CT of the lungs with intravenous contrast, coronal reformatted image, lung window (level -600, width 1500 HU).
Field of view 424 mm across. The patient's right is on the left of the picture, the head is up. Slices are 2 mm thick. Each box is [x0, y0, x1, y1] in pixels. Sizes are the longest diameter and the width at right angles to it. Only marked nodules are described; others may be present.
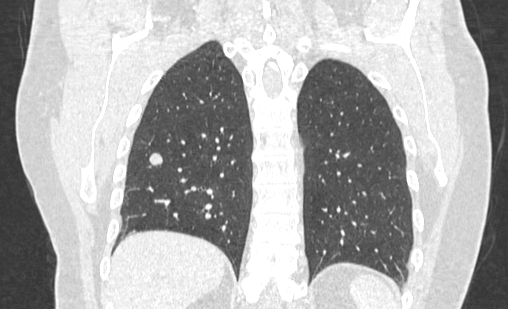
{"findings": "Solid nodule in the mid zone of the right lung, about 1.2 x 1.0 cm.", "appearance": "It is of uniform soft-tissue density and hides the vessels within it.", "position": "[150, 152, 162, 164].", "impression": "1.2 cm solid nodule in the right mid zone."}